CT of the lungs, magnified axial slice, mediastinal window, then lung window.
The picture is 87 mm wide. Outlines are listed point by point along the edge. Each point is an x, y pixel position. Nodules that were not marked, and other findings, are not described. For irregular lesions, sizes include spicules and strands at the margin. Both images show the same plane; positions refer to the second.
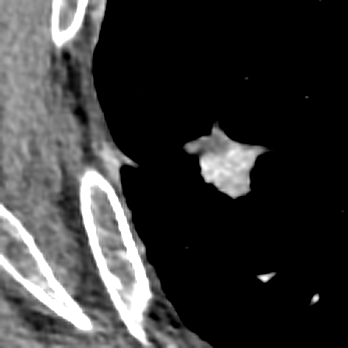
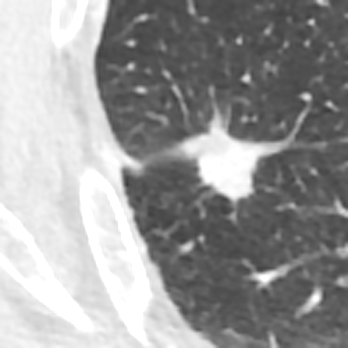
On this image: Irregular solid nodule in the lung, about 21 by 18 mm. It is dense throughout, with no ground-glass part. It is of soft-tissue attenuation, about 100 HU. Its outline runs through 214,125 207,136 186,143 184,148 198,155 206,182 213,183 230,197 239,197 249,191 255,157 266,149 235,142.
Conclusion: Solid nodule in the lung, 21 mm.